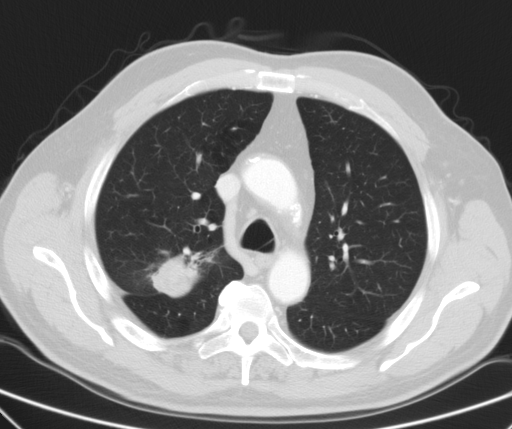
CT of the chest with intravenous contrast, an overview slice, then enlarged views.
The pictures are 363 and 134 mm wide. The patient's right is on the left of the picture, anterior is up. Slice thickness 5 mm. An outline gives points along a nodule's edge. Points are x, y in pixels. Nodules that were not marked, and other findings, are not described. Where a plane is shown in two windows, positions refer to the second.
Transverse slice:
There is a solid mass in the right upper zone, posteriorly, surrounded by aerated lung, measuring about 34 by 27 mm. Its edge follows 195,264 190,264 186,266 179,258 169,260 159,269 156,275 152,276 154,287 167,295 173,297 187,293 190,290 191,285 197,275.
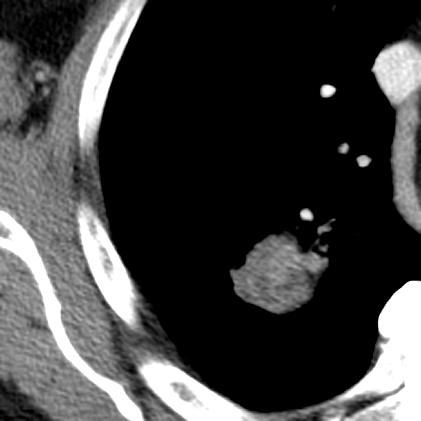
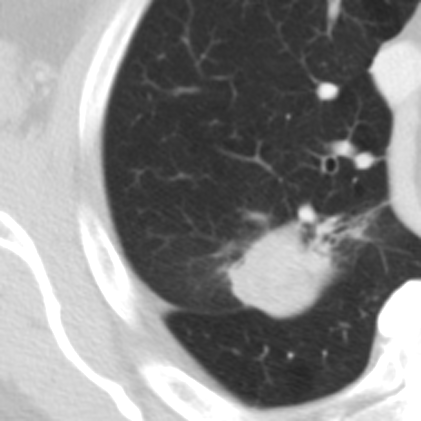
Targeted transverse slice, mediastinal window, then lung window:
The mass measures about 34 by 27 mm here. On the soft-tissue window it remains visible, about 20 HU. Its outline runs through 326,243 306,247 297,234 289,229 268,234 245,255 239,267 230,270 234,295 276,317 309,308 315,302 318,290 331,268.
Impression: Solid mass in the right upper lung, up to 34 mm on these images.